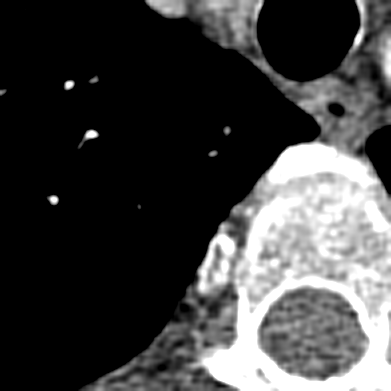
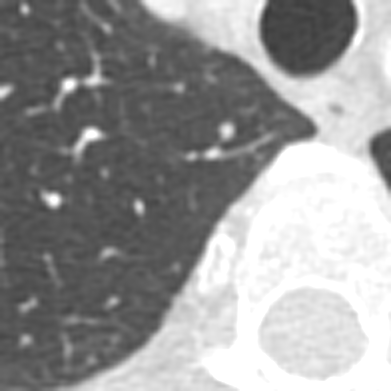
CT of the lungs, multiplanar views of a nodule.
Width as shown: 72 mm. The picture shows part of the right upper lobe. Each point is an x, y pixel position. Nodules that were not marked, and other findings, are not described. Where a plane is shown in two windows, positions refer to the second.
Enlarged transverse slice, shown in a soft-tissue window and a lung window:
This slice shows a nodule of about 4 mm in the right upper lobe. Position: (227, 133).
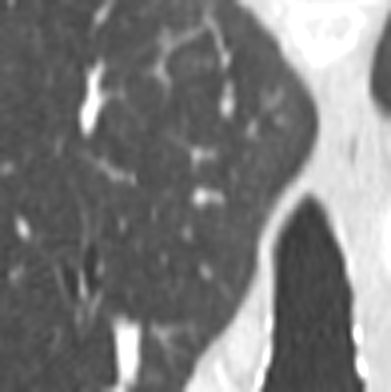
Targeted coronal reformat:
A nodule is seen in the right upper lobe; it measures about 5 by 3 mm on this plane. Location on the image: (227, 111).
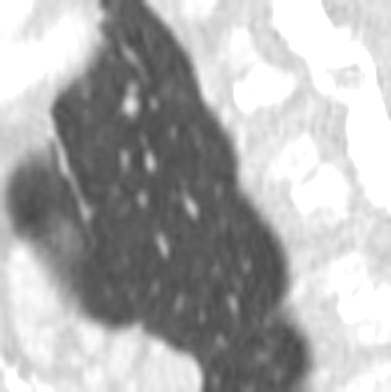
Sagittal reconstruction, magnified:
Nodule in the right upper lobe, about 5 by 3 mm. Position: (132, 105).
Conclusion: Nodule in the right upper lobe. It measures 4 mm on its widest slice and 5 mm from top to bottom, volume about 32 mm³.